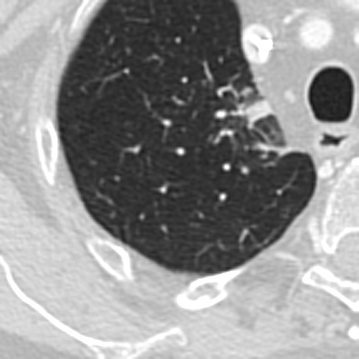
CT of the chest, series of six magnified axial images, cranial to caudal, lung window.
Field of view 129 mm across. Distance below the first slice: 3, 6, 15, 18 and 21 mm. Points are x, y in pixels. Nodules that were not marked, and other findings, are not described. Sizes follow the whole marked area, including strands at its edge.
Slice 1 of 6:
This slice shows a solid nodule of about 1.0 x 0.7 cm in the lung. Location on the image: (260, 109).
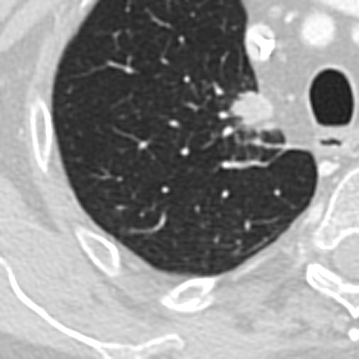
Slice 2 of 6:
It measures about 1.6 x 1.3 cm on this slice.
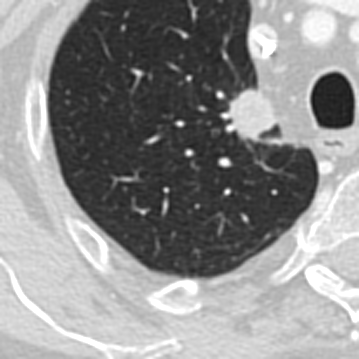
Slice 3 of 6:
About 1.8 x 1.7 cm here.
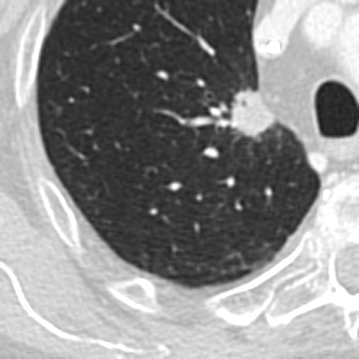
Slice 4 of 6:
The nodule measures about 1.6 x 1.6 cm here.
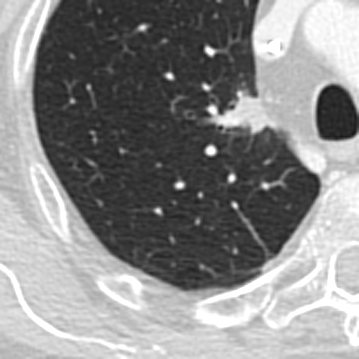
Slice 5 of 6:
It measures about 2.4 x 1.2 cm on this slice.
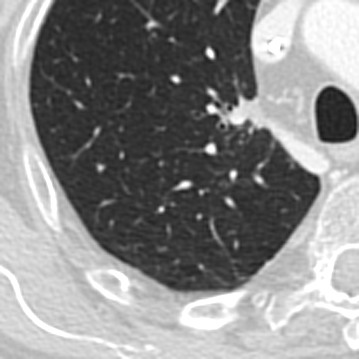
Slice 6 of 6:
At this level it is about 1.2 x 0.9 cm.
Conclusion: Solid nodule in the lung, up to 2.4 cm on these images.